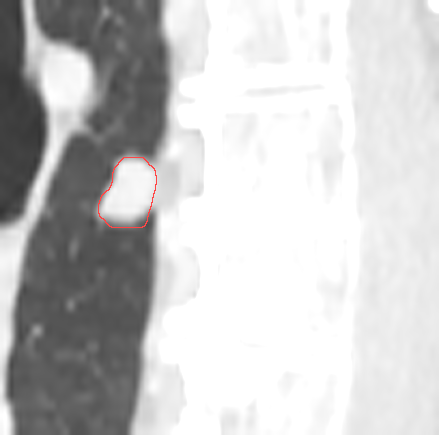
Chest CT, targeted sagittal reformatted image, lung window.
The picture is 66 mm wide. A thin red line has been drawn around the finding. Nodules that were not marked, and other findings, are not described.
- Findings: There is a solid lesion in the lung, measuring about 1.1 x 0.7 cm.
- Impression: Solid lesion in the lung, 1.1 cm.